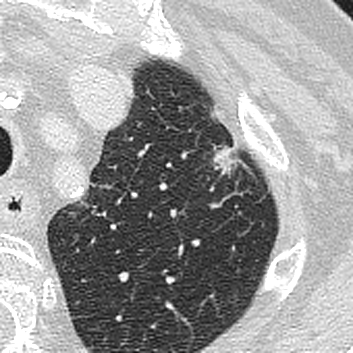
Chest CT, series of seven enlarged axial images, cranial to caudal, lung window (level -450, width 1500 HU).
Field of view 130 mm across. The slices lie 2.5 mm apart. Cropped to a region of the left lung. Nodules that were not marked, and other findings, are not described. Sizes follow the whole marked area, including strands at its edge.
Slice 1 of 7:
There is a solid lung nodule in the left lung, measuring about 13 x 11 mm.
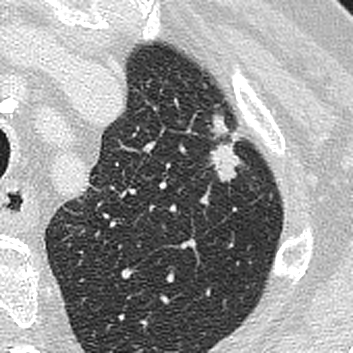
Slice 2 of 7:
This slice shows a solid lung nodule of about 26 x 14 mm in the left lung.
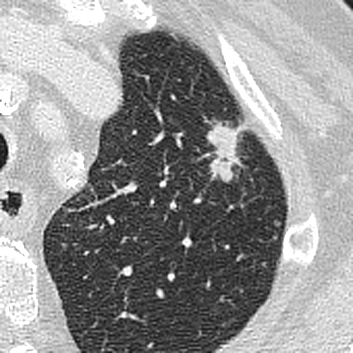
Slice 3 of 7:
Irregularly shaped solid lung nodule in the left lung, close to the pleura, about 25 x 16 mm.
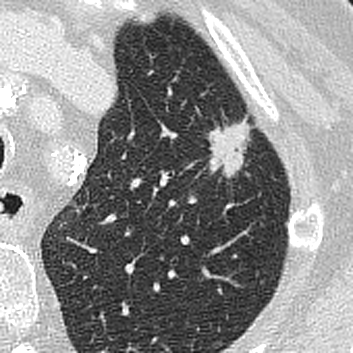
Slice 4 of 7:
Solid lung nodule in the left lung, peripheral, about 26 x 17 mm. It is of uniform soft-tissue density and hides the vessels within it.
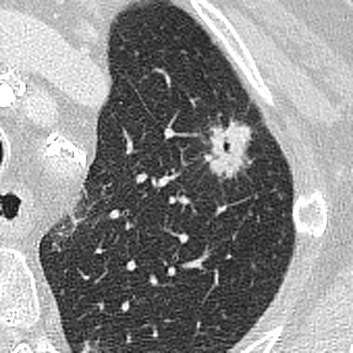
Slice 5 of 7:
This slice shows a solid lung nodule of about 23 x 20 mm in the left lung, subpleural.
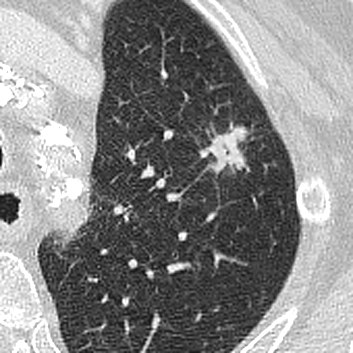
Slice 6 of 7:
This slice shows a solid lung nodule of about 21 x 17 mm in the left lung.
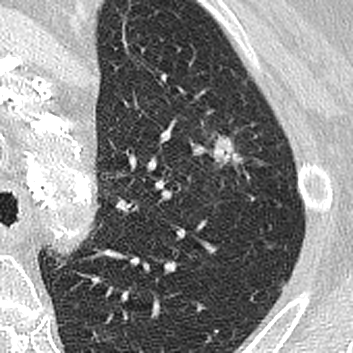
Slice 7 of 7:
This slice shows a solid lung nodule of about 14 x 10 mm in the left lung.
Summary: Solid lung nodule in the left lung, up to 26 mm on these images.